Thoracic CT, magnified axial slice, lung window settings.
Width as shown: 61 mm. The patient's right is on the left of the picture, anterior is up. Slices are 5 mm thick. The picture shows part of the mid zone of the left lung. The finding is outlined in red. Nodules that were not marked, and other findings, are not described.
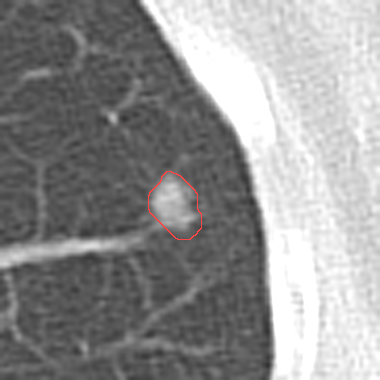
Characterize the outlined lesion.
This slice shows a pulmonary nodule of about 11 by 8 mm in the left mid zone, peripheral.